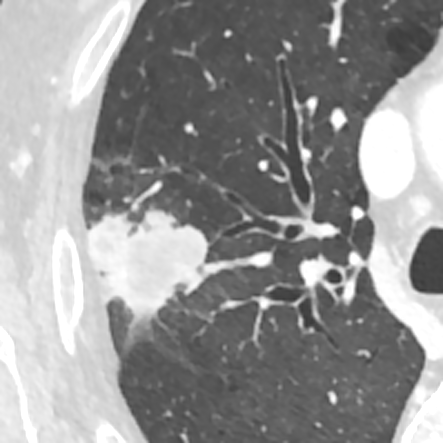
Thoracic CT, enlarged axial image, lung window.
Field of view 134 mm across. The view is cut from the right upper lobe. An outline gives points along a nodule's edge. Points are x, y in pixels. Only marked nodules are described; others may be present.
A solid lung mass is seen in the right upper lobe; it measures about 38 x 36 mm on this slice. Its outline runs through 158,207 150,207 139,222 129,209 107,211 87,234 89,261 107,305 121,304 134,324 161,313 176,293 190,295 204,278 208,239.